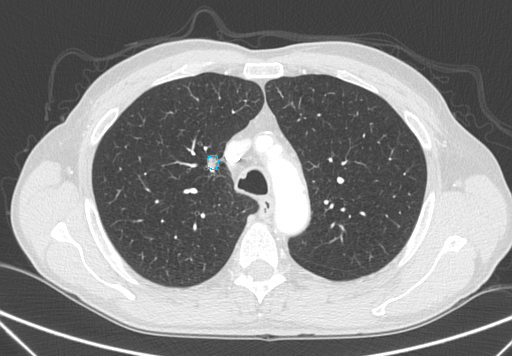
CT of the lungs, transverse slice, lung window settings.
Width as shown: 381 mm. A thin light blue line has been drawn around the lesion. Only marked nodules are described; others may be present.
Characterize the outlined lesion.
There is a solid nodule in the right upper lobe, measuring about 1.0 x 0.8 cm.